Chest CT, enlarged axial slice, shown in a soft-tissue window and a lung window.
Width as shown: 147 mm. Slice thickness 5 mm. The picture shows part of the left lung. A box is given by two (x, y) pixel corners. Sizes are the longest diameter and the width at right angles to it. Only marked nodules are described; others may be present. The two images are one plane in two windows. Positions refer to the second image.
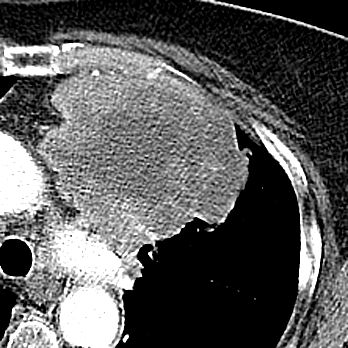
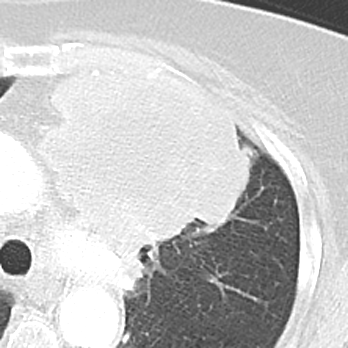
{"findings": "There is a solid mass in the left lung, measuring about 92 x 78 mm.", "appearance": "It is of uniform soft-tissue density and hides the vessels within it. On the soft-tissue window it remains visible, about 50 HU.", "position": "It lies within (41, 74)-(251, 278).", "impression": "92 mm solid mass in the left lung."}